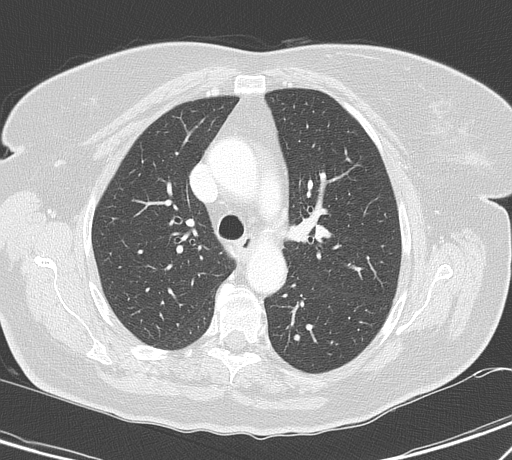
CT of the chest, contrast-enhanced, transverse slice, lung window (level -600, width 1600 HU).
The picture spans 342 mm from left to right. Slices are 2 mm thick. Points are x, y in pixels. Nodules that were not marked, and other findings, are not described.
Description: A nodule is seen in the upper zone of the left lung, posterior, surrounded by aerated lung; it measures about 5 mm on this slice. Location on the image: (297, 338).
IMPRESSION: Upper zone of the left lung: nodule, 5 mm.